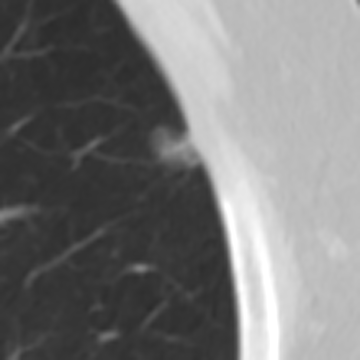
Thoracic CT, series of three enlarged axial images, cranial to caudal, lung window settings.
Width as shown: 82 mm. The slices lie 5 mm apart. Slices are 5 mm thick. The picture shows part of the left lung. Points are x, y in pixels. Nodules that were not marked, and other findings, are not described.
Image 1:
This slice shows a nodule of about 1.2 x 0.8 cm in the left lung.
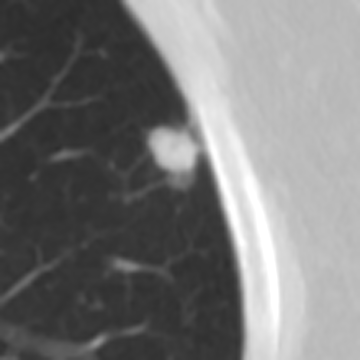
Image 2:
At this level it is about 1.3 x 1.0 cm.
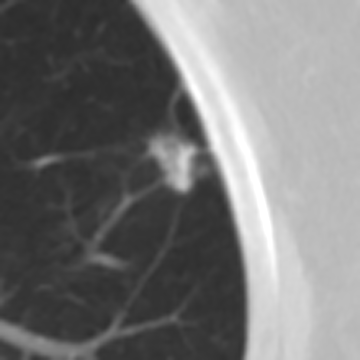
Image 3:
The nodule measures about 0.8 x 0.7 cm here. Position: (173, 155).
Impression: Nodule in the left lung, up to 1.3 cm on these images.